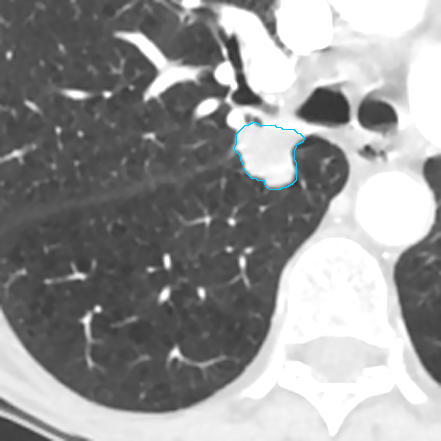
CT of the lungs, transverse slice, magnified, lung window settings.
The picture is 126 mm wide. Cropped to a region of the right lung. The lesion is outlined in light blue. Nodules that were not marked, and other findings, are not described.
Solid lung nodule in the right lung, about 21 by 18 mm.